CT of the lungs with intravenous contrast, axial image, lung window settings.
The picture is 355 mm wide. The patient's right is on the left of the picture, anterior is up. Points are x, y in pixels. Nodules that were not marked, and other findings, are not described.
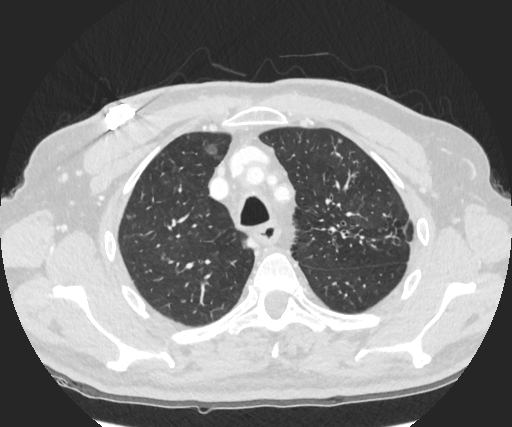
A nodule is seen in the right upper lung; it measures about 4 mm on this slice. It lies at (128, 216).